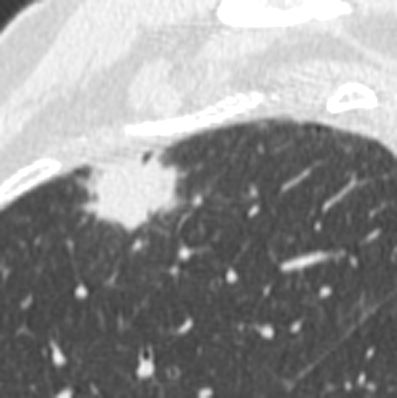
Thoracic CT, enlarged sagittal reconstruction, lung window settings.
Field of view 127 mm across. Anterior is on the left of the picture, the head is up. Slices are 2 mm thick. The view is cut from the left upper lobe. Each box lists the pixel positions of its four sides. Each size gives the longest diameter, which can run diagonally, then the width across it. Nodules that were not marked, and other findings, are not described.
{"findings": "A solid lung mass is seen in the left upper lobe; it measures about 3.5 x 2.4 cm on this plane.", "appearance": "It is dense throughout, with no ground-glass part.", "position": "It lies within left=77, top=154, right=186, bottom=228.", "impression": "Left upper lobe: solid lung mass, 3.5 cm."}